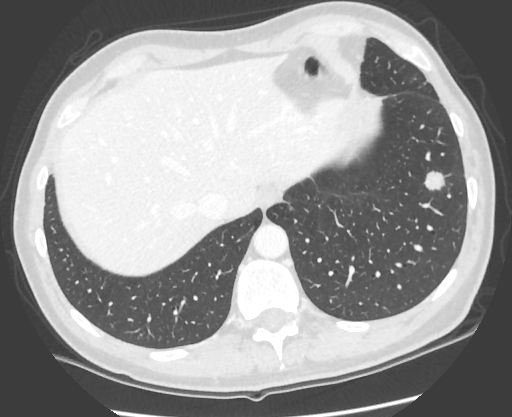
Chest CT with intravenous contrast, axial image at the level of the lower lung zones, lung window (level -600, width 1600 HU).
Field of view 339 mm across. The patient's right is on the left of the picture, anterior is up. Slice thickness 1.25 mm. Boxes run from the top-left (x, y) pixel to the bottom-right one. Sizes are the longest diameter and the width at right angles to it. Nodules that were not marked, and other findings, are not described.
Description: This slice shows a solid pulmonary nodule of about 13 by 11 mm in the left lower zone. It is dense throughout, with no ground-glass part. Its bounding box is (427, 173) to (442, 188).